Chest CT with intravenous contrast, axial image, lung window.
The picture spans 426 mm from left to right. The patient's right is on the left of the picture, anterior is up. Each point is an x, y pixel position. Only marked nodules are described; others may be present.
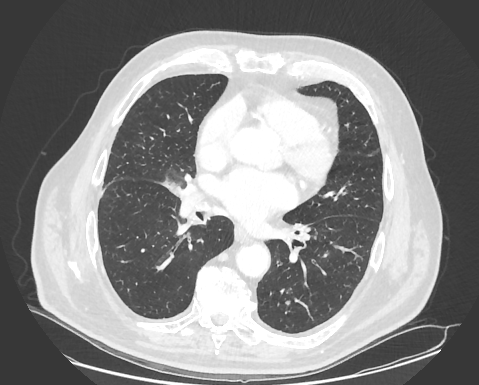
{"findings": "A nodule is seen in the left lung, posteriorly; it measures about 0.4 x 0.4 cm on this slice. It is larger on the slices below.", "position": "(288, 303)."}